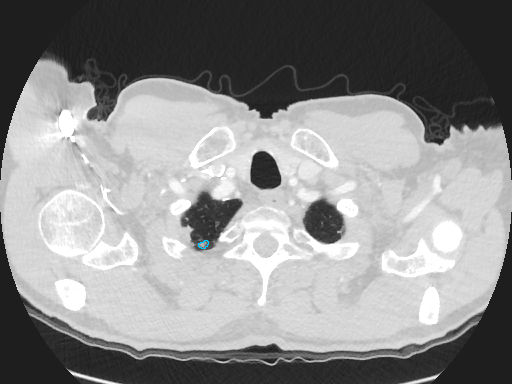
CT of the lungs with intravenous contrast, axial slice, lung window settings.
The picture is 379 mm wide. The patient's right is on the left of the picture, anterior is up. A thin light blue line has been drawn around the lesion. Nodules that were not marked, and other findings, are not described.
Description: This slice shows a pulmonary nodule of about 6 by 4 mm in the right upper lobe, posteriorly.
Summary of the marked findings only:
Right upper lobe: pulmonary nodule, 6 mm.